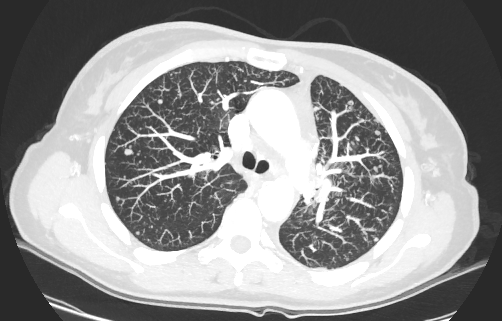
Thoracic CT, contrast-enhanced, axial MIP over 10 mm, lung window (level -550, width 1400 HU).
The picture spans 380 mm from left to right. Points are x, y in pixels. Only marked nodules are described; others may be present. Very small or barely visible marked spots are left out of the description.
On this image: This projection shows at least eight nodules. (1) 4 mm nodule in the upper zone of the right lung, posterior, at (118, 199). (2) Irregular nodule or cluster of touching nodules, 10 x 8 mm, in the right lung, at (128, 152). (3) Nodule, 5 mm, in the upper zone of the right lung, anteriorly, at (160, 102). (4) 9 x 5 mm nodule in the left lung, anterior, at (351, 103). (5) 3 mm nodule in the left lung, posterior, at (371, 230). (6) 6 x 4 mm nodule in the left lung, at (376, 168). (7) 6 mm nodule in the left lung, posterior, at (376, 239). (8) 6 mm nodule in the left lung, at (378, 133).
Impression: Multiple pulmonary nodules in both lungs, up to 10 mm here.